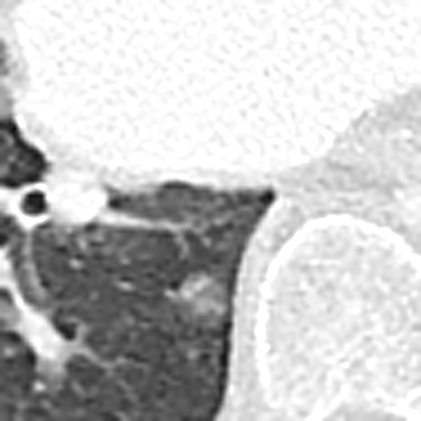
Chest CT, enlarged transverse slice, lung window.
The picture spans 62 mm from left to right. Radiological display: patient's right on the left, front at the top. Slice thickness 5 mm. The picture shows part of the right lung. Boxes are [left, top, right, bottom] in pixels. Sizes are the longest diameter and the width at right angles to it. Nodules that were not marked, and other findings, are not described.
- Findings: This slice shows a solid nodule of about 7 mm in the right lung.
- Position: It lies within [184, 278, 227, 317].